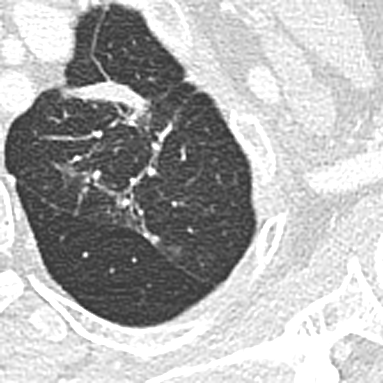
CT of the lungs, series of eight enlarged axial images, cranial to caudal, lung window.
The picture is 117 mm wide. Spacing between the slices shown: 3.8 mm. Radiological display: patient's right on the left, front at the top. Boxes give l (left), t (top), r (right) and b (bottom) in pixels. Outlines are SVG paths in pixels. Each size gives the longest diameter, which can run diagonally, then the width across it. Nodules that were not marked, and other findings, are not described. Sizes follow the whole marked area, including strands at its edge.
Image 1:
A solid mass is seen in the lung; it measures about 27 by 9 mm on this slice. Location on the image: l=64, t=83, r=150, b=118.
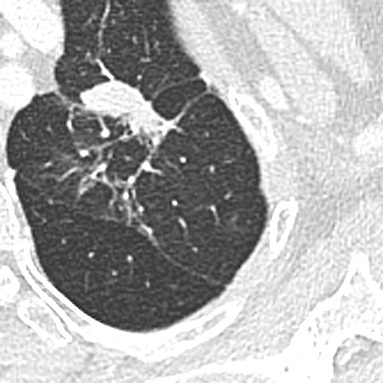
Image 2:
At this level it is about 33 by 16 mm. It lies within l=80, t=83, r=182, b=148.
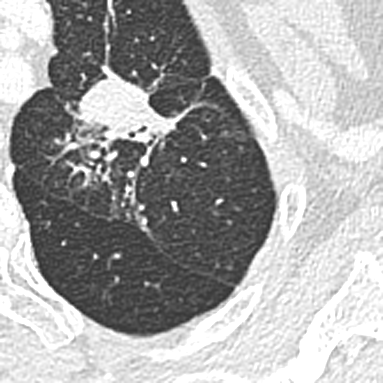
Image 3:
About 30 by 20 mm here. Its bounding box is l=80, t=69, r=177, b=143.
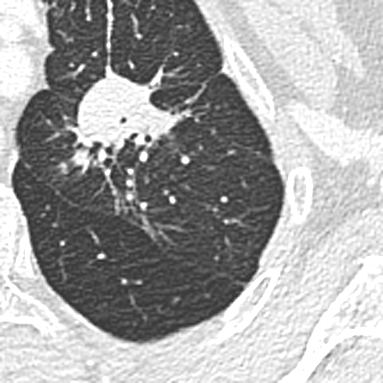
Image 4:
It measures about 40 by 27 mm on this slice. It is dense throughout, with no ground-glass part. It lies within l=72, t=67, r=192, b=170.
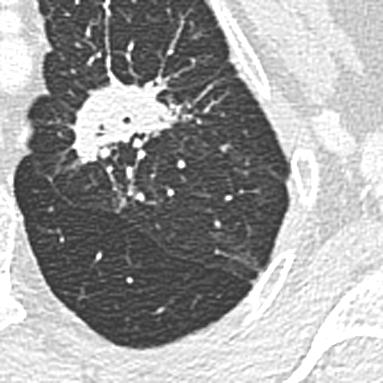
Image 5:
About 38 by 25 mm here. Position: l=72, t=74, r=193, b=164.
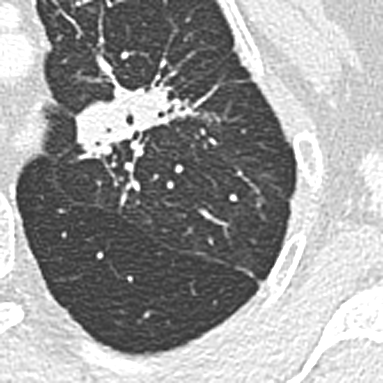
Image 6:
About 38 by 19 mm here. Position: l=76, t=85, r=196, b=157.
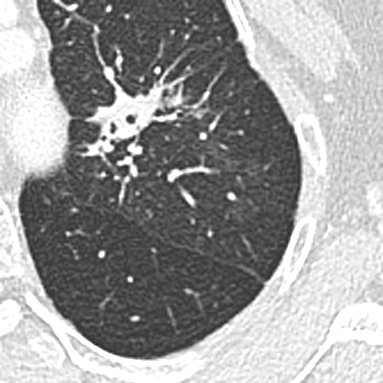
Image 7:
The mass measures about 34 by 16 mm here. Location on the image: l=85, t=83, r=180, b=157.
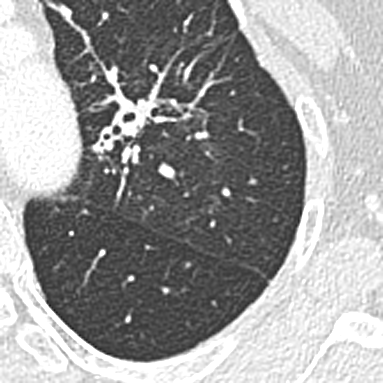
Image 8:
At this level it is about 33 by 15 mm. Its edge follows M164 74L146 99L129 101L117 86L115 94L103 102H115L119 109L92 147L95 155H108L118 141L136 139L157 108Z.
Conclusion: Solid mass in the lung, up to 40 mm on these images. A lung mass over 3 cm is treated as cancer until proven otherwise and usually needs PET/CT and tissue sampling.